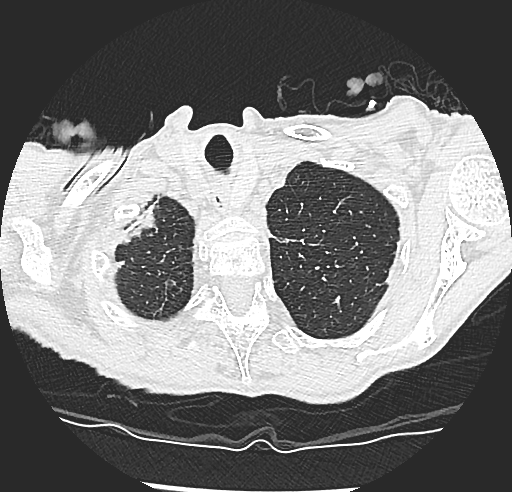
Chest CT, non-contrast, series of six axial images, cranial to caudal, lung window settings.
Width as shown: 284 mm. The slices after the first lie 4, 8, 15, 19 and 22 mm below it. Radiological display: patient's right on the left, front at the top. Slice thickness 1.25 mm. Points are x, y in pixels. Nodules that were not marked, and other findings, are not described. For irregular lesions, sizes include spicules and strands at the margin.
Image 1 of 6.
Irregular mass or group of merging nodules in the right lung, about 34 by 15 mm. Location on the image: (146, 221).
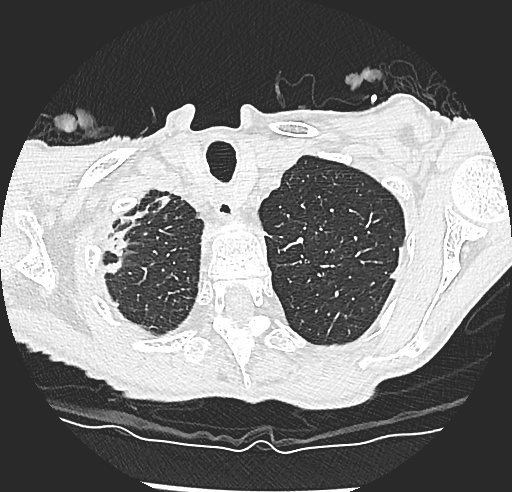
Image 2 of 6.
There is an irregular mass or group of merging nodules in the right lung, in contact with the chest wall pleura, measuring about 55 by 19 mm. It is dense throughout, with no ground-glass part. It lies at (116, 243).
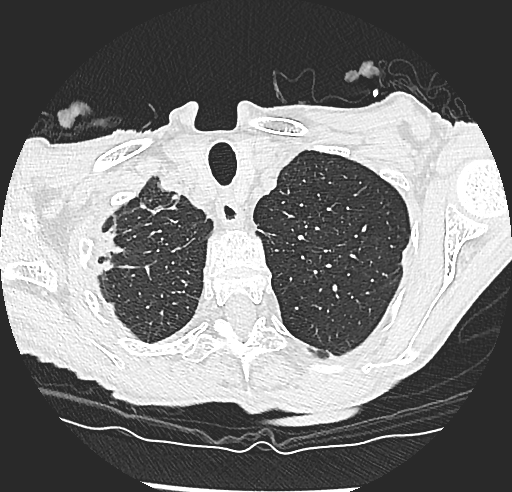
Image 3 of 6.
This slice shows a group of merging nodules or irregular mass of about 30 by 15 mm in the right lung. Position: (108, 245).
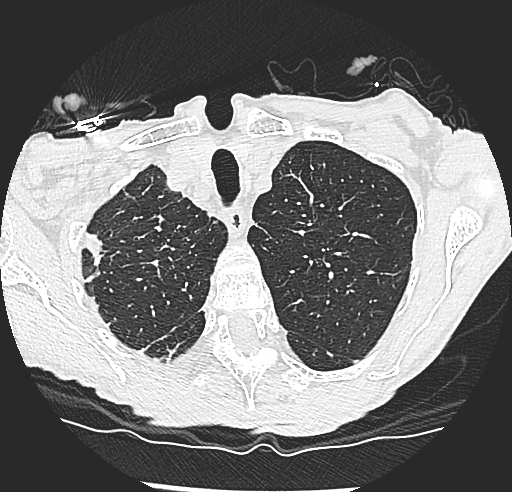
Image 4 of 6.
This slice shows a cluster of touching nodules or irregular nodule of about 29 by 13 mm in the right lung. Location on the image: (91, 242).
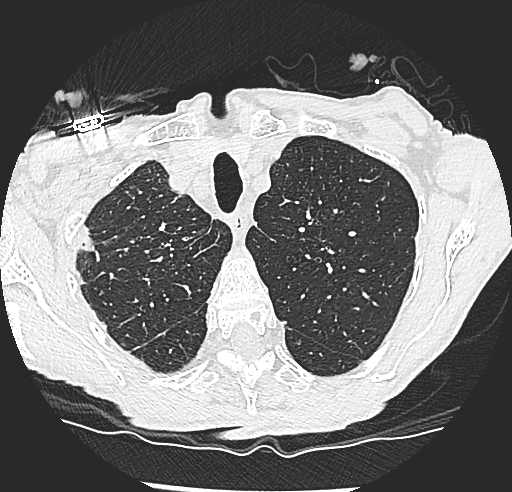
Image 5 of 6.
A solid lesion is seen in the right lung; it measures about 16 by 9 mm on this slice. It is larger on the slices above. Location on the image: (85, 241).
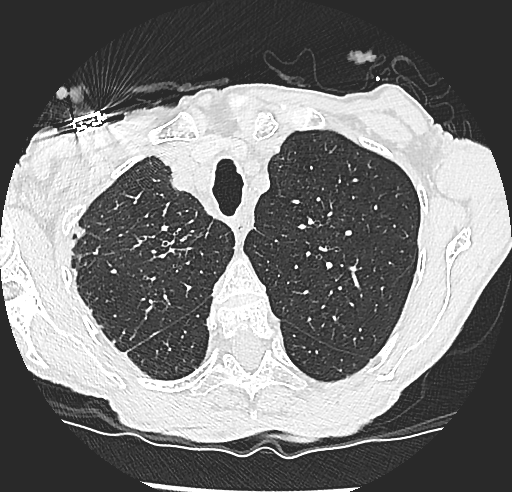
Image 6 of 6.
An irregular nodule or cluster of touching nodules is seen in the right lung; it measures about 14 by 6 mm on this slice. This slice passes near its lower edge. It lies at (79, 230).
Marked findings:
Solid lesion in the right lung, up to 55 mm on these images.